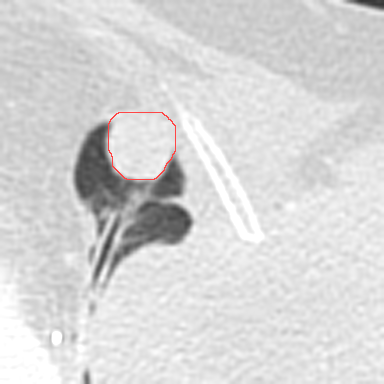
CT of the chest, enlarged axial image, lung window settings.
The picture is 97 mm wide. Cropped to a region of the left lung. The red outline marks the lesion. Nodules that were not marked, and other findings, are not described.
Findings: This slice shows a solid nodule of about 1.8 x 1.8 cm in the left lung. It is of uniform soft-tissue density and hides the vessels within it.
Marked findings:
Solid nodule in the left lung, 1.8 cm.